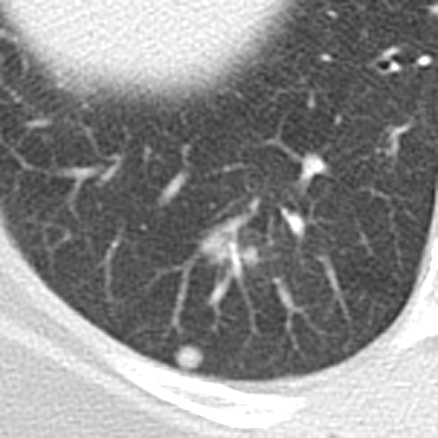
Chest CT, magnified axial image, lung window.
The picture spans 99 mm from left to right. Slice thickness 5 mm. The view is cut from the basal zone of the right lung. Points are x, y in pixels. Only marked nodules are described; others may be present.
Findings: This slice shows two pulmonary nodules. (1) Nodule, 7 mm, in the right lung, abutting the pleura, at (187, 356). (2) Solid nodule, 8 mm, in the right basal lung, at (219, 246).
IMPRESSION: Two pulmonary nodules, the largest 8 mm on this slice.